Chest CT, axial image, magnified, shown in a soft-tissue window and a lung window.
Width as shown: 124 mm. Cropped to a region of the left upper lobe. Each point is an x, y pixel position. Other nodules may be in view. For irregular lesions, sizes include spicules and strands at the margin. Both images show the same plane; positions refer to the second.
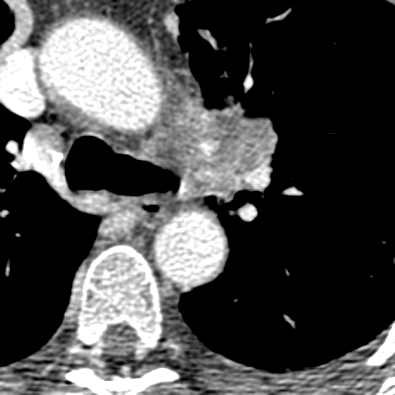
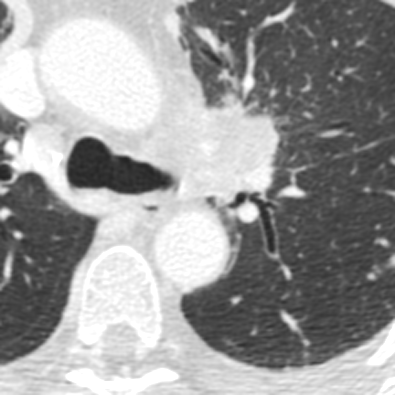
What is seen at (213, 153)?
Irregular solid lung mass in the left upper lobe, against the mediastinum or hilum, about 44 by 41 mm. It is of soft-tissue attenuation, about 80 HU.